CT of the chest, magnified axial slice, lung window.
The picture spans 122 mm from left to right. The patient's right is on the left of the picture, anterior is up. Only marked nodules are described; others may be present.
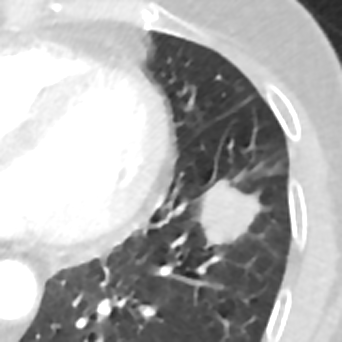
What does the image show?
Solid nodule in the lung, about 23 by 20 mm.
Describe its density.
It is dense throughout, with no ground-glass part.